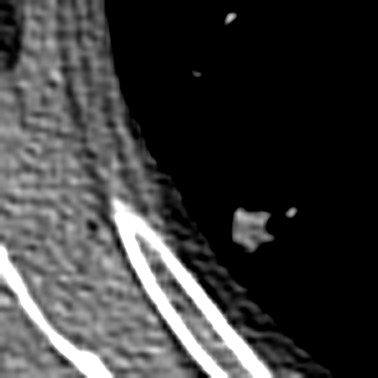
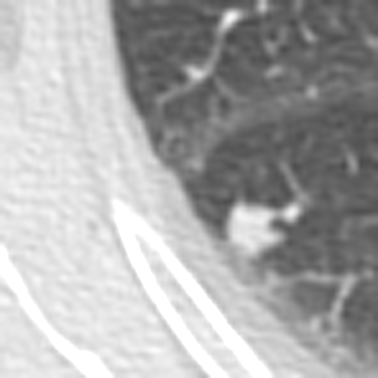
Chest CT, magnified axial slice, mediastinal window, then lung window.
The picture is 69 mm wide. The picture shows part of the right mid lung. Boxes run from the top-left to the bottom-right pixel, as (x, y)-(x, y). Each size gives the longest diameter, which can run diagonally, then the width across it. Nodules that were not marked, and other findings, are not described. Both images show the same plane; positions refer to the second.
Description: A solid nodule is seen in the right mid lung; it measures about 12 x 10 mm on this slice. It lies within (230, 204)-(288, 263).
Impression: Solid nodule in the mid zone of the right lung, 12 mm.